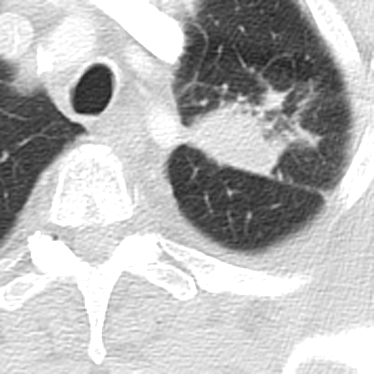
Chest CT, series of six enlarged axial images, cranial to caudal, lung window settings.
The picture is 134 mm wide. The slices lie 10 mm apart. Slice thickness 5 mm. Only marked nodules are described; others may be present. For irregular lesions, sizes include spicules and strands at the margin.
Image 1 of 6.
There is a solid mass in the lung, measuring about 38 x 29 mm.
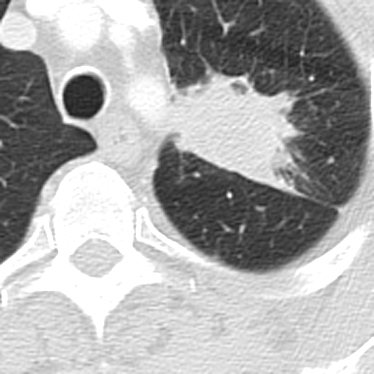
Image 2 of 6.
This slice shows a lobulated or irregular solid mass of about 56 x 40 mm in the lung, abutting the mediastinal or hilar structures. It is of uniform soft-tissue density and hides the vessels within it.
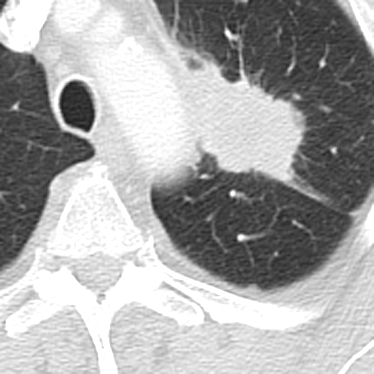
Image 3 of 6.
Solid mass in the lung, against the mediastinum or hilum, about 53 x 35 mm.
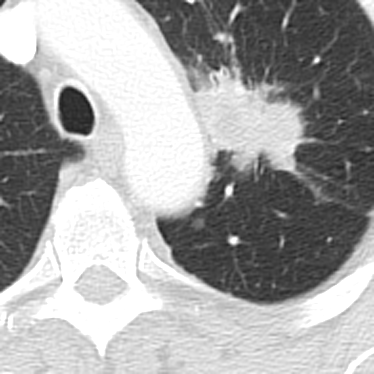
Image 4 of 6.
This slice shows a solid mass of about 45 x 31 mm in the lung.
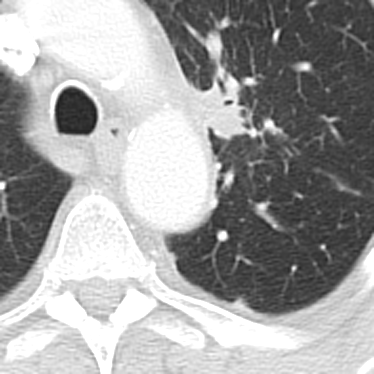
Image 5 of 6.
Solid mass in the lung, about 21 x 15 mm.
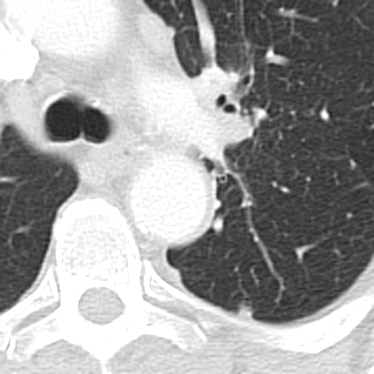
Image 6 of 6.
There is a solid mass in the lung, measuring about 27 x 13 mm.
Summary: Solid mass in the lung, up to 56 mm on these images.